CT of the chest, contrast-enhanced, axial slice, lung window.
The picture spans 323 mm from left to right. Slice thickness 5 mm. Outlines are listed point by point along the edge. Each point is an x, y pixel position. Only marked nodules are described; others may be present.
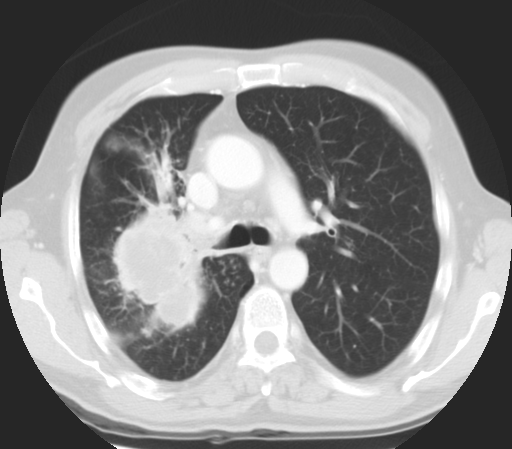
- Findings: There is a solid mass in the right upper lobe, measuring about 9.0 x 6.1 cm.
- Position: Its edge follows 140,197 138,211 118,238 115,260 127,291 150,310 141,333 151,338 161,327 177,328 201,313 206,289 199,254 210,247 198,213.